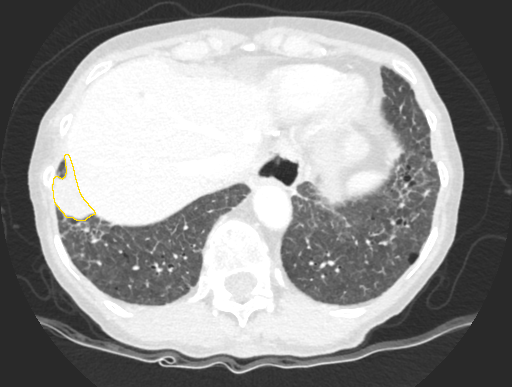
Chest CT with intravenous contrast, axial image, lung window settings.
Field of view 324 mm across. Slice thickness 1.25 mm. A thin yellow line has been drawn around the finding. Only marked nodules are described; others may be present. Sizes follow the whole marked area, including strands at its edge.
This slice shows a solid lesion of about 42 by 22 mm in the right basal zone.